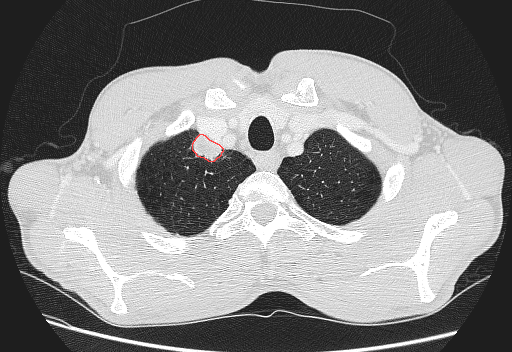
Thoracic CT with intravenous contrast, axial image, lung window.
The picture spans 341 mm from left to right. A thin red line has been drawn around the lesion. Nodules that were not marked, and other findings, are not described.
A solid nodule is seen in the right upper lobe, anteriorly, abutting the mediastinal or hilar structures; it measures about 2.0 x 1.6 cm on this slice. It is dense throughout, with no ground-glass part.